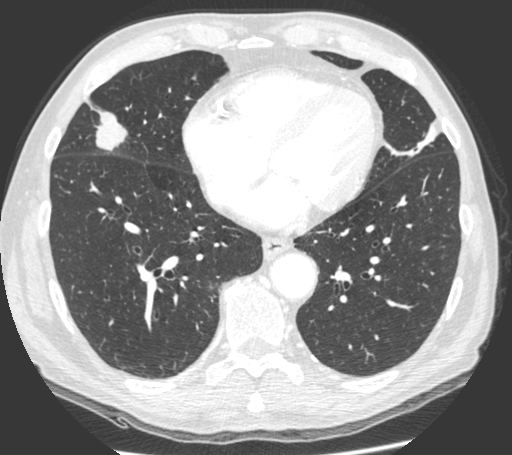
CT of the lungs with intravenous contrast, transverse slice, lung window.
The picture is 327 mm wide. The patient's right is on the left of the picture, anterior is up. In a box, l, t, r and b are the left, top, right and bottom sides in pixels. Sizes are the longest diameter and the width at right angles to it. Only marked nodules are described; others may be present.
Description: A solid mass is seen in the lower zone of the right lung, anteriorly; it measures about 25 x 20 mm on this slice. Its bounding box is l=97, t=112, r=125, b=149.